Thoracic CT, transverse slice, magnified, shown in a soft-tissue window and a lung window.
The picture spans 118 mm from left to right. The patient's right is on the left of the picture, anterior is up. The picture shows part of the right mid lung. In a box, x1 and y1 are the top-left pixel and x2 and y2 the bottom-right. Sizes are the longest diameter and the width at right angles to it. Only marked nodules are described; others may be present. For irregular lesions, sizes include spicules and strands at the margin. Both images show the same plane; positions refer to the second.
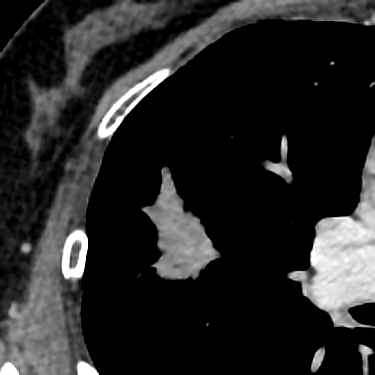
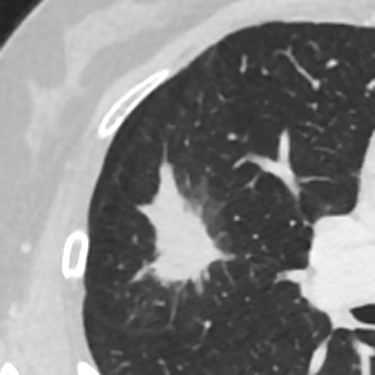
There is an irregularly shaped solid mass in the right mid zone, measuring about 38 by 34 mm. On the soft-tissue window it remains visible, about 20 HU. Its bounding box is x1=129 y1=167 x2=233 y2=282.